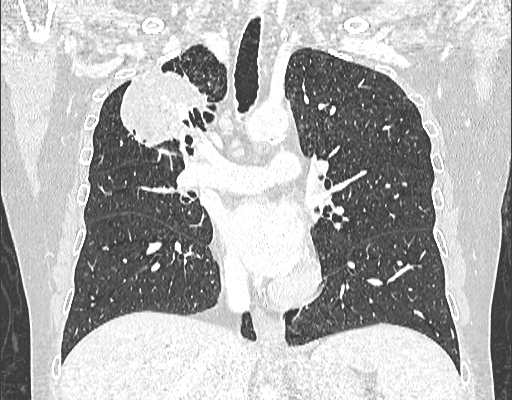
CT of the chest, coronal reformatted image, lung window settings.
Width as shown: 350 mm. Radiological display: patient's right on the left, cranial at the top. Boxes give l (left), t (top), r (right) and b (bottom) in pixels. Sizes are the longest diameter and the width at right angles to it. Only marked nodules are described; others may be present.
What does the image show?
There is a solid mass in the right lung, measuring about 61 x 50 mm.
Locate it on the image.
Location on the image: l=121, t=71, r=207, b=143.